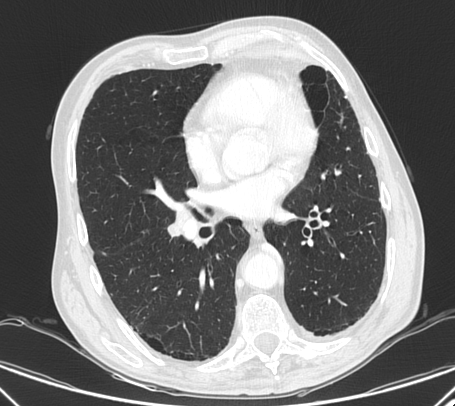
CT of the chest, contrast-enhanced, an overview slice, then enlarged views.
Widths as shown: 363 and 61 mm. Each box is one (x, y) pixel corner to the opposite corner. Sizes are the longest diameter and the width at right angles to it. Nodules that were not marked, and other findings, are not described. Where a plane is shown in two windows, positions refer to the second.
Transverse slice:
There is a solid pulmonary nodule in the right mid zone, abutting the mediastinal or hilar structures, measuring about 12 by 10 mm. It lies within (168, 224) to (180, 236).
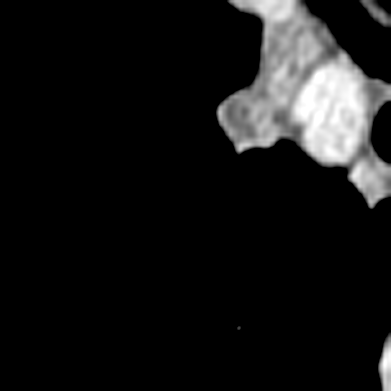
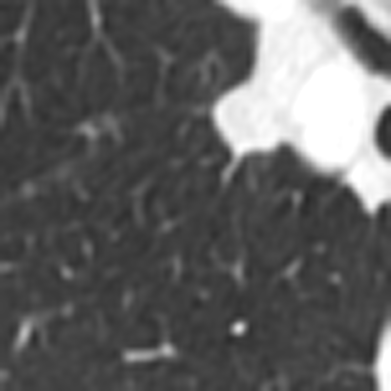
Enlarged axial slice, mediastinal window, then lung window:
This slice shows a solid pulmonary nodule of about 12 by 10 mm in the mid zone of the right lung, abutting the mediastinal or hilar structures. Its bounding box is (216, 87) to (282, 153).
Impression: Solid pulmonary nodule in the right mid lung, up to 12 mm on these images.